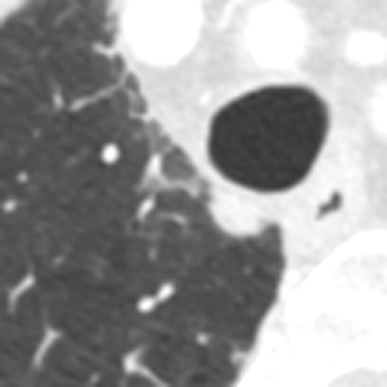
CT of the chest, targeted axial image, lung window (level -600, width 1500 HU).
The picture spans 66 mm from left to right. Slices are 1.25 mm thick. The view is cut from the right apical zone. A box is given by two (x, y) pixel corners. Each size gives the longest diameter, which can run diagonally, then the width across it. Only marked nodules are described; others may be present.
There is a solid pulmonary nodule in the right apical lung, abutting the mediastinal or hilar structures, measuring about 10 x 6 mm. It lies within (212, 197)-(267, 238).